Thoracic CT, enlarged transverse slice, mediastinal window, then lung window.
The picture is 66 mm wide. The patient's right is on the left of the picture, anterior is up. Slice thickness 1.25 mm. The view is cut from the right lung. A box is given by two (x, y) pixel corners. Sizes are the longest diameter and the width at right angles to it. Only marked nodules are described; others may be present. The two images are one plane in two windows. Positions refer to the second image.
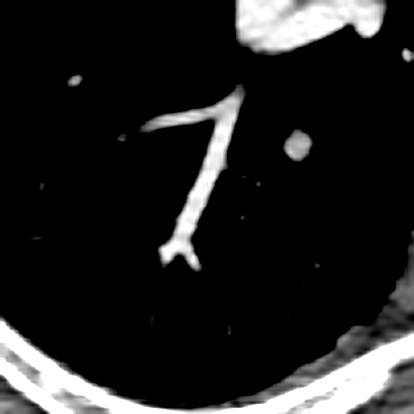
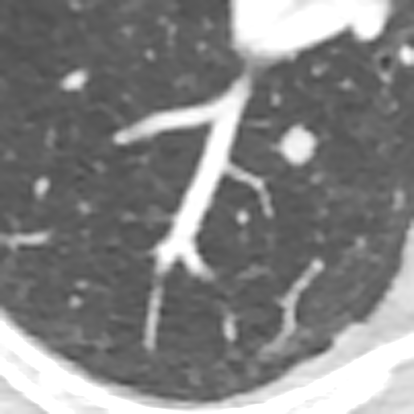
FINDINGS: There is a solid nodule in the right lung, surrounded by aerated lung, measuring about 6 mm. It is dense throughout, with no ground-glass part. It lies within (283, 127)-(315, 163).
Conclusion: Right lung: solid nodule, mean diameter 6 mm.